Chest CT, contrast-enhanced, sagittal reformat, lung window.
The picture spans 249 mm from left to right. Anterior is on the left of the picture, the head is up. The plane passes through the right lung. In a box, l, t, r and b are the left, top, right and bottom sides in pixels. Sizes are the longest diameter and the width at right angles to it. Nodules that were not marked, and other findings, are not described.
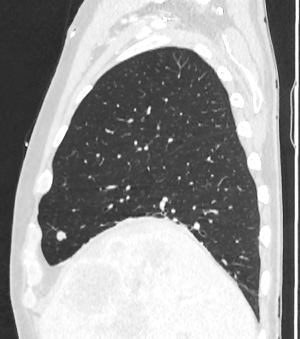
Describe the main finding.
A round solid pulmonary nodule is seen in the right lower lung, anteriorly; it measures about 0.8 x 0.8 cm on this plane.
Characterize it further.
It is dense throughout, with no ground-glass part.
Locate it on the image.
Its bounding box is l=57, t=231, r=66, b=240.